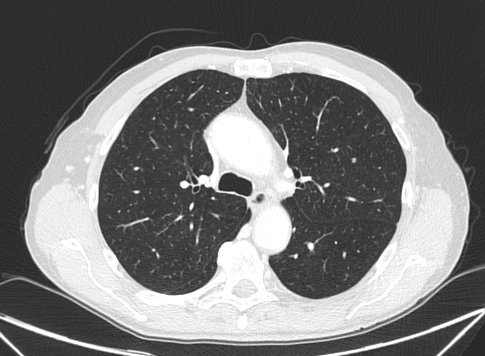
Chest CT with intravenous contrast, six axial slices from top to bottom, lung window settings.
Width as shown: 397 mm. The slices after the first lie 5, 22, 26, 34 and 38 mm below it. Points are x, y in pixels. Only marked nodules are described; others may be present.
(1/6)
No nodule is marked on this slice.
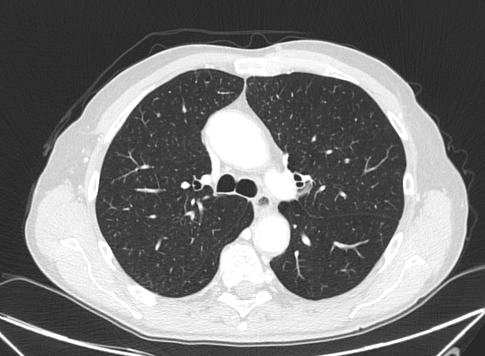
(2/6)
No nodule is marked on this slice.
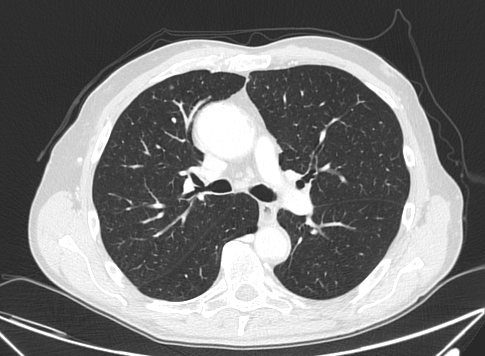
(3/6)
This slice shows a lung nodule of about 0.5 x 0.4 cm in the mid zone of the right lung, anteriorly. This slice passes near its upper edge. It lies at (171, 87).
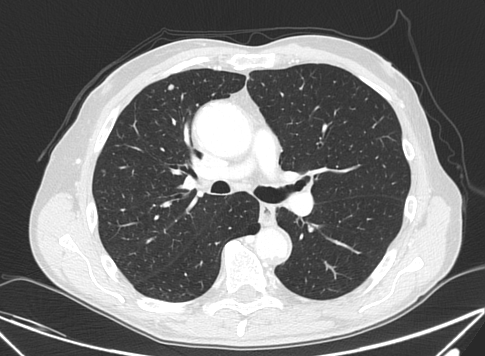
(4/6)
A lung nodule is seen in the mid zone of the right lung, anterior, subpleural; it measures about 0.7 x 0.6 cm on this slice. It lies at (171, 87).
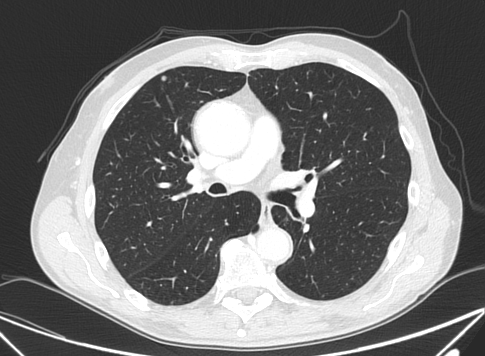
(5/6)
A lung nodule is seen in the right mid lung, anterior, subpleural; it measures about 0.6 x 0.6 cm on this slice. Location on the image: (164, 78).
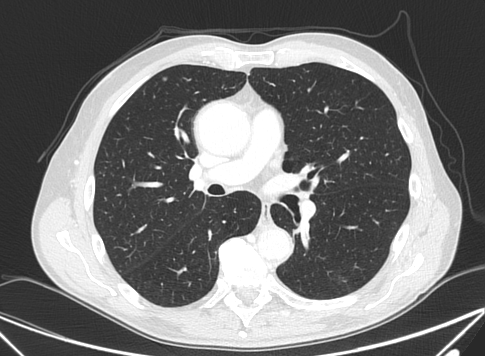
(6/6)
There is a lung nodule in the mid zone of the right lung, anteriorly, measuring about 0.4 x 0.3 cm. This slice passes near its lower edge. Position: (165, 78).
Impression: These slices show two nodules in the right lung.